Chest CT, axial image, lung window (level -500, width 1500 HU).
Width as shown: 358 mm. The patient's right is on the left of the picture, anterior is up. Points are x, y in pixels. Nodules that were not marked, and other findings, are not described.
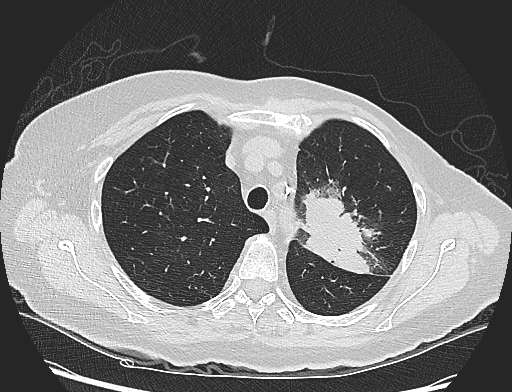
Description: There is a solid mass in the left upper lobe, measuring about 7.0 x 4.0 cm. Location on the image: (335, 238).